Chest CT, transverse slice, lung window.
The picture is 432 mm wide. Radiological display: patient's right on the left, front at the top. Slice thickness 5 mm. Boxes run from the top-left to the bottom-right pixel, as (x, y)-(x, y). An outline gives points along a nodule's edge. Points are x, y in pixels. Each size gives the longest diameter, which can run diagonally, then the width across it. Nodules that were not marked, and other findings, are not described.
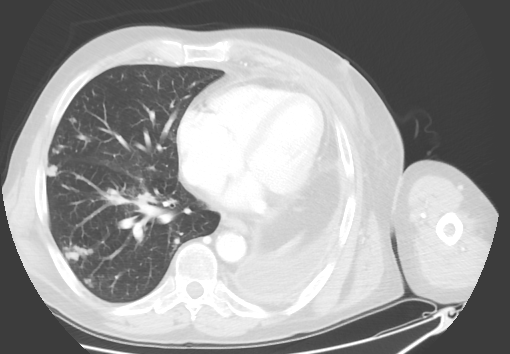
This slice shows six pulmonary nodules. (1) Nodule, 12 x 10 mm, in the right lung, within (47, 165)-(57, 177). (2) Solid nodule, 13 x 9 mm, in the right lung, posteriorly, abutting the pleura, outline (65, 253) (65, 257) (68, 260) (76, 260) (79, 257) (77, 252). (3) Nodule, 6 mm, in the right lung, anterior, within (70, 118)-(76, 123). (4) Nodule, 8 x 6 mm, in the right lung, posteriorly, within (84, 278)-(92, 286). (5) 4 mm nodule in the right lung, posteriorly, surrounded by aerated lung, at (90, 251). (6) 5 mm nodule, posterior, at (177, 241).